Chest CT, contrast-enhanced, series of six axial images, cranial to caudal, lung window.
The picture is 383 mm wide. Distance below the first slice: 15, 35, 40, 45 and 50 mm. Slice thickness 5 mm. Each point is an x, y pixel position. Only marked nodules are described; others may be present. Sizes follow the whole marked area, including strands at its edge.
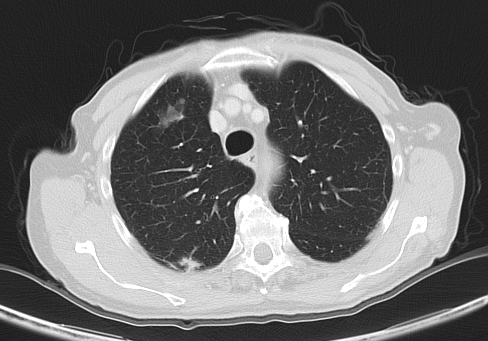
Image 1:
At least three nodules are seen on this slice. (1) 21 by 15 mm cluster of touching nodules or irregular nodule in the right upper lobe, anteriorly, at (173, 115). (2) 7 by 5 mm nodule in the right upper lobe, anteriorly, at (181, 101). (3) 19 by 11 mm nodule in the right upper zone, posteriorly, abutting the pleura, at (190, 264).
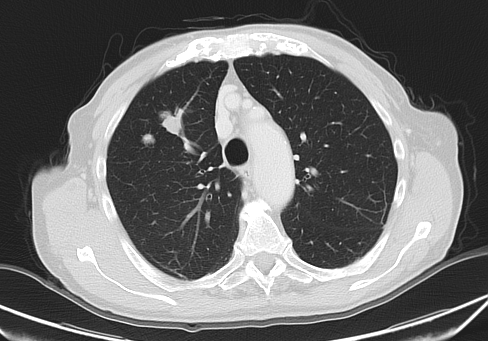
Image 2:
This slice shows at least two nodules. (1) Nodule, 11 by 9 mm, in the upper zone of the right lung, surrounded by aerated lung, at (148, 139). (2) 22 by 18 mm irregular nodule or cluster of touching nodules in the right upper lobe, anteriorly, surrounded by aerated lung, at (173, 124).
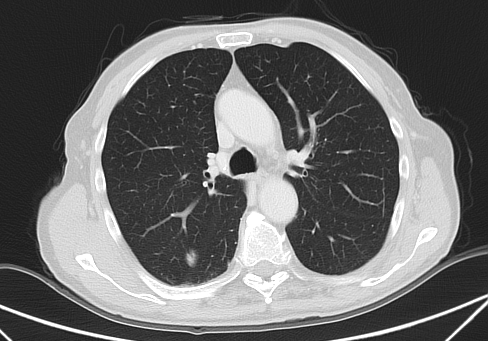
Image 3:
This slice shows an oval nodule of about 13 by 8 mm in the right upper zone, posteriorly. It lies at (192, 258).
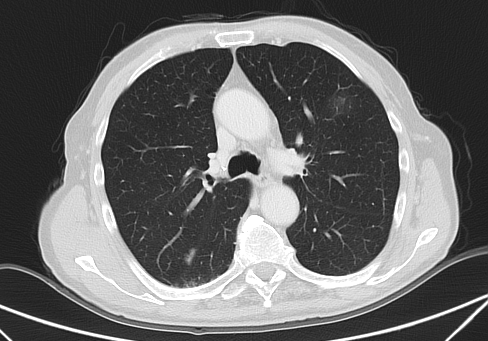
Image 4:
This slice shows a nodule of about 15 by 7 mm in the upper zone of the right lung, posteriorly. It lies at (189, 257).
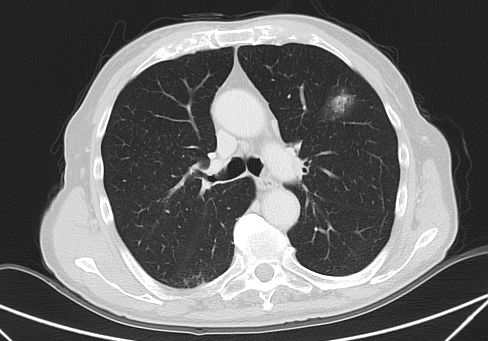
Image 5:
There is an irregular nodule or cluster of touching nodules in the left lung, anterior, measuring about 22 by 16 mm. Position: (339, 103).
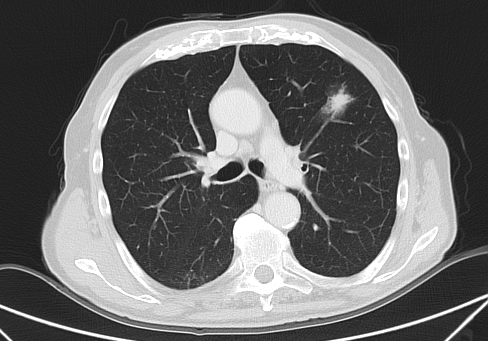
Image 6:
Cluster of touching nodules or irregular nodule in the left lung, anteriorly, about 28 by 16 mm. It lies at (337, 104).
Conclusion: Multiple pulmonary nodules in both lungs.